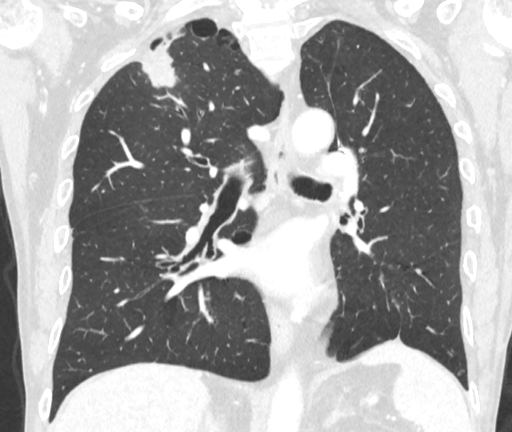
CT of the chest, contrast-enhanced, coronal reconstruction, lung window settings.
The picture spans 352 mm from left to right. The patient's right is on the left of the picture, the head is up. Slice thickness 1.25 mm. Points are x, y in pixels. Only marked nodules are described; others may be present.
FINDINGS: A solid mass is seen in the right upper lobe; it measures about 3.3 x 2.5 cm on this plane. It is of uniform soft-tissue density and hides the vessels within it. Location on the image: (157, 63).
IMPRESSION: Right upper lobe: solid mass, 3.3 cm.